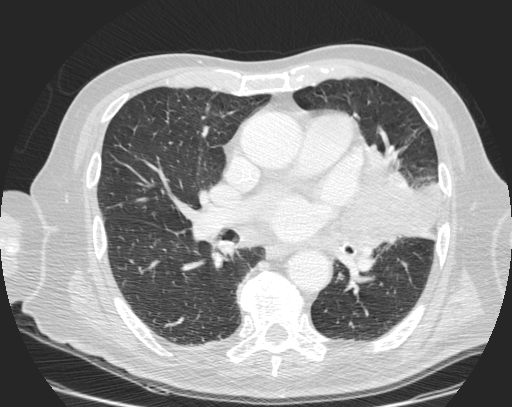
Chest CT with intravenous contrast, four axial slices from top to bottom, lung window.
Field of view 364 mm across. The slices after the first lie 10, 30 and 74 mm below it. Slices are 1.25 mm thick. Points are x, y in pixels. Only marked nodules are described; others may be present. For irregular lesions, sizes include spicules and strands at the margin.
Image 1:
Irregular solid mass in the left mid zone, about 10.0 x 7.9 cm. It lies at (387, 207).
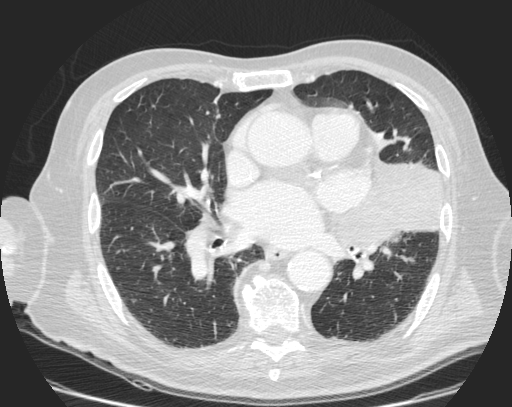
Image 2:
This slice shows a lobulated or irregular solid mass of about 8.6 x 6.6 cm in the mid zone of the left lung. Location on the image: (402, 197).
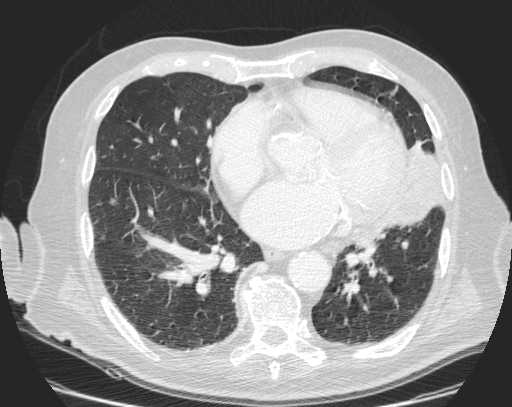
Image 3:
This slice shows a solid mass of about 7.7 x 4.3 cm in the left mid zone. Location on the image: (422, 189).
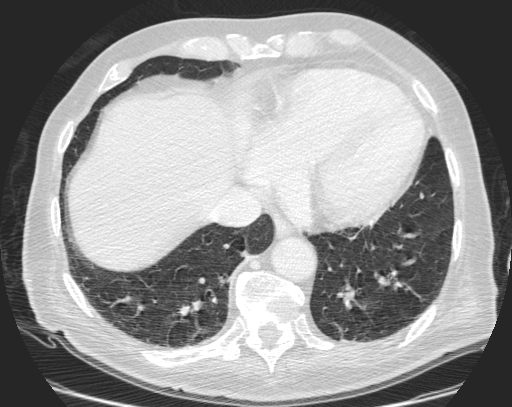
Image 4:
No nodule is recorded at this level.
Conclusion: Solid mass in the mid zone of the left lung, up to 10.0 cm on these images.